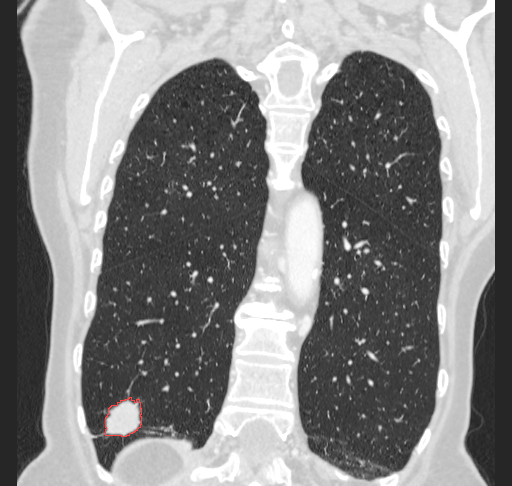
CT of the chest with intravenous contrast, coronal reformat, lung window settings.
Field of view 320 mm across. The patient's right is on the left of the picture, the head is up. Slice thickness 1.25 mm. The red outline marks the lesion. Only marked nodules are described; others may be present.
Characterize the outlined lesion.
There is a solid nodule in the right lower lobe, measuring about 30 x 21 mm.
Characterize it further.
It is dense throughout, with no ground-glass part.